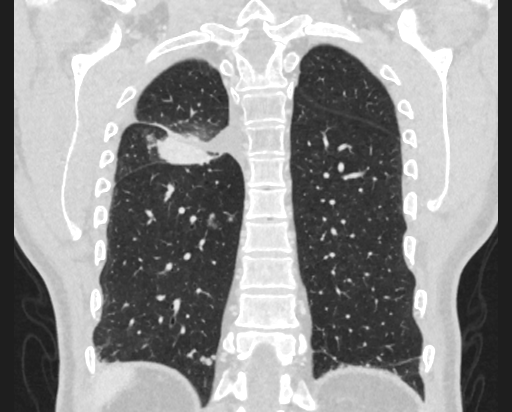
Thoracic CT, coronal reconstruction, lung window settings.
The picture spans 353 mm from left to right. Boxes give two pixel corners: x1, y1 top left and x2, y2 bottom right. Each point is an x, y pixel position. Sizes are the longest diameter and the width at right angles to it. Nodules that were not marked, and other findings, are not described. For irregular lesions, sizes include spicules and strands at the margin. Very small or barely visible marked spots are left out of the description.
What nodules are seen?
At least three lesions are seen on this plane. (1) Irregular mass or group of merging nodules, 52 x 23 mm, in the upper zone of the right lung, within x1=146 y1=126 x2=218 y2=164. (2) 8 x 4 mm cluster of touching nodules or irregular nodule in the mid zone of the right lung, within x1=208 y1=213 x2=214 y2=224. (3) 4 x 2 mm nodule in the right mid lung, at (229, 220).